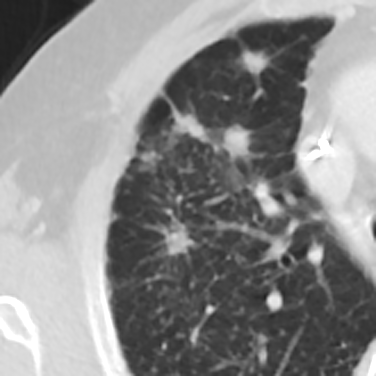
Thoracic CT, series of seven magnified axial images, cranial to caudal, lung window.
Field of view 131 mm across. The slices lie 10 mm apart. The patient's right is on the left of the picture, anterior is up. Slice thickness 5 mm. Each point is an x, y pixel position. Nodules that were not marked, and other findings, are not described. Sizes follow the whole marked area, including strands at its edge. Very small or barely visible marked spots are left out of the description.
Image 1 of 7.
At least seven nodules are seen on this slice. (1) 10 x 7 mm lesion, at (150, 159). (2) Lesion, 10 x 10 mm, at (180, 243). (3) Cluster of touching nodules or irregular nodule, 14 x 13 mm, at (188, 123). (4) 13 x 12 mm lesion, at (236, 144). (5) 10 x 8 mm nodule, at (257, 63). (6) Nodule, 5 x 3 mm, surrounded by aerated lung, at (263, 339). (7) Nodule, 13 x 9 mm, at (281, 245).
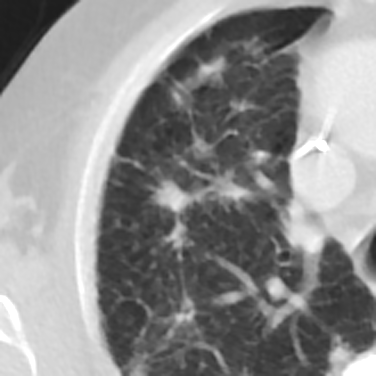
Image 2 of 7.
At least six nodules are seen on this slice. (1) 29 x 16 mm cluster of touching nodules or irregular nodule, at (170, 193). (2) Nodule, 11 x 6 mm, at (185, 313). (3) 12 x 6 mm lesion, at (207, 150). (4) Nodule, 14 x 8 mm, close to the pleura, at (216, 72). (5) Lesion, 16 x 11 mm, at (225, 186). (6) Cluster of touching nodules or irregular nodule, 14 x 5 mm, surrounded by aerated lung, at (242, 109).
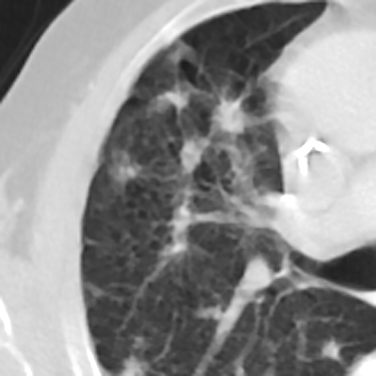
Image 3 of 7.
There are seven pulmonary nodules on this slice. (1) 11 x 10 mm nodule, subpleural, at (125, 173). (2) Nodule, 5 x 3 mm, at (139, 344). (3) 10 x 9 mm lesion, at (176, 97). (4) 22 x 8 mm lesion, at (183, 220). (5) 11 x 8 mm lesion, at (193, 156). (6) 15 x 12 mm nodule, at (233, 119). (7) Nodule, 8 mm, at (332, 349).
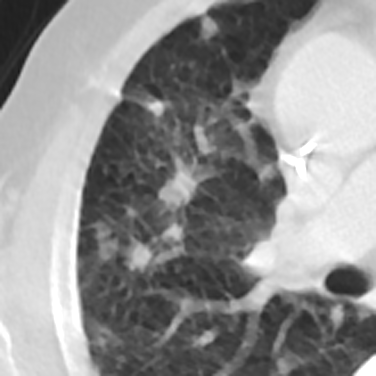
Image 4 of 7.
This slice shows at least six nodules. (1) Lesion, 14 x 9 mm, at (109, 243). (2) 5 x 3 mm nodule, away from the chest wall, at (134, 213). (3) 12 x 10 mm lesion, at (137, 259). (4) 9 mm lesion, at (174, 232). (5) Lesion, 20 x 12 mm, at (179, 193). (6) Nodule, 9 x 6 mm, close to the pleura, at (211, 30).
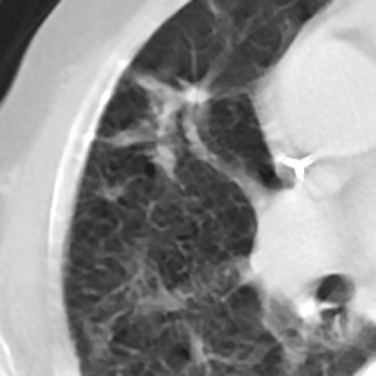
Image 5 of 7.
At least two lesions are seen on this slice. (1) Nodule, 12 x 7 mm, subpleural, at (114, 195). (2) 39 x 33 mm group of merging nodules or irregular mass, peripheral, at (155, 133).
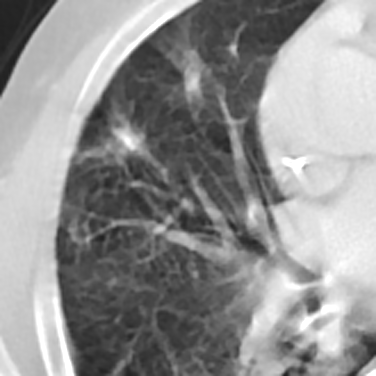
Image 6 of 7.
At least two nodules are seen on this slice. (1) Lesion, 11 x 9 mm, at (131, 139). (2) 14 x 8 mm lesion, at (193, 78).
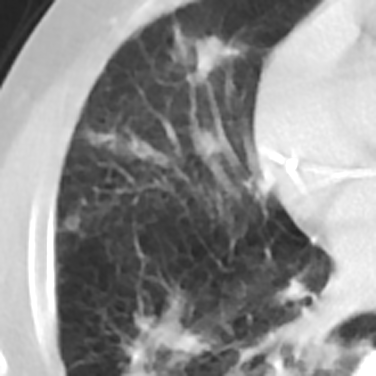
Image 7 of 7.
This slice shows at least four nodules. (1) 7 mm nodule, at (73, 225). (2) 15 x 9 mm irregular nodule or cluster of touching nodules, at (154, 160). (3) 9 x 7 mm nodule, at (208, 149). (4) 22 x 14 mm cluster of touching nodules or irregular nodule, at (212, 52).
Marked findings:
These slices show multiple lesions.